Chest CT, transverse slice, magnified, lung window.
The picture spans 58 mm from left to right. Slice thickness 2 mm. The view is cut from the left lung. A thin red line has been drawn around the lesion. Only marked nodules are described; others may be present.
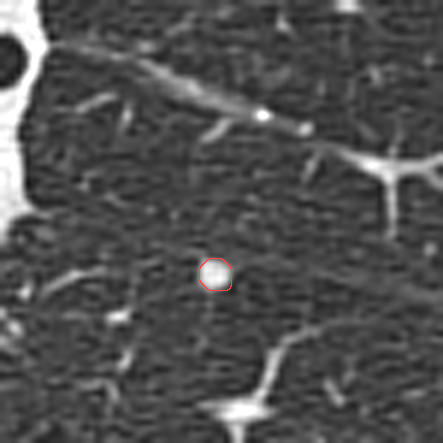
- Findings: This slice shows a nodule of about 0.4 x 0.4 cm in the left lung, away from the chest wall.